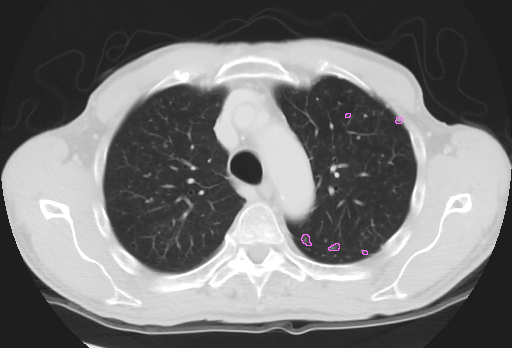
Chest CT with intravenous contrast, transverse slice, lung window (level -450, width 1500 HU).
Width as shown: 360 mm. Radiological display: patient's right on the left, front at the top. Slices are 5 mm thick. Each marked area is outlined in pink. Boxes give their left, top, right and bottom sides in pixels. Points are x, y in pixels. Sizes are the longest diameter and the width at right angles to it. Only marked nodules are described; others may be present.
{"findings": "There are five pulmonary nodules on this slice. (1) Pulmonary nodule, 7 by 5 mm, in the upper zone of the left lung, posteriorly, within left=302, top=235, right=310, bottom=244. (2) Pulmonary nodule, 6 by 4 mm, in the left upper zone, posterior, within left=329, top=244, right=338, bottom=249. (3) Pulmonary nodule, 3 mm, in the left upper zone, anterior, away from the chest wall, at (347, 115). (4) 3 mm pulmonary nodule in the left upper zone, posteriorly, peripheral, at (364, 252). (5) 4 mm pulmonary nodule in the left upper zone, anterior, against the costal pleura, at (399, 120).", "impression": "Five pulmonary nodules in the left lung, the largest 7 mm on this slice."}